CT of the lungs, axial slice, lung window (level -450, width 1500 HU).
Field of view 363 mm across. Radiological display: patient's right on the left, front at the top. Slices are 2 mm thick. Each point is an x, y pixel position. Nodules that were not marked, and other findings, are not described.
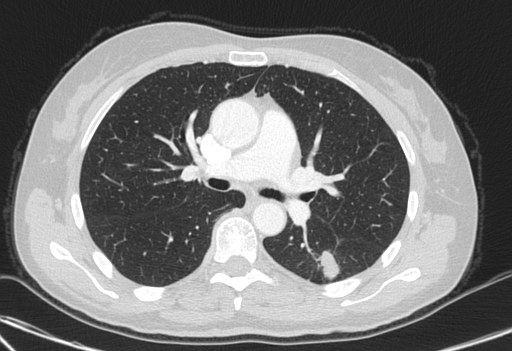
FINDINGS: This slice shows a solid nodule of about 22 by 12 mm in the mid zone of the left lung, posteriorly. Position: (331, 271).